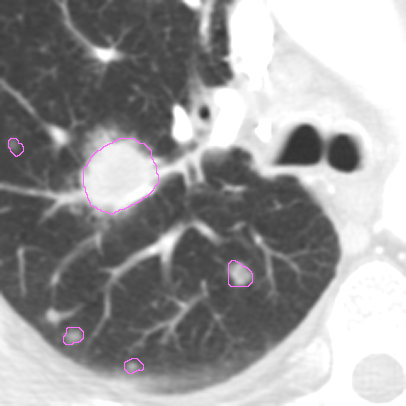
CT of the chest, enlarged axial slice, lung window settings.
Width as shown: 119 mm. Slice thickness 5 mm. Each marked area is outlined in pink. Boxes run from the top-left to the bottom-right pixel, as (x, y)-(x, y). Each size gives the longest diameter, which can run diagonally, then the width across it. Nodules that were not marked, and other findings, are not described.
Findings: This slice shows five pulmonary nodules. (1) Nodule, 4 mm, surrounded by aerated lung, within (10, 140)-(21, 154). (2) 5 mm nodule, peripheral, within (65, 329)-(81, 342). (3) 23 x 19 mm nodule, within (85, 140)-(156, 212). (4) Nodule, 5 mm, abutting the pleura, within (126, 360)-(141, 371). (5) 7 mm nodule, away from the chest wall, within (230, 262)-(250, 284).
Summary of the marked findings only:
Five pulmonary nodules, the largest 23 mm on this slice.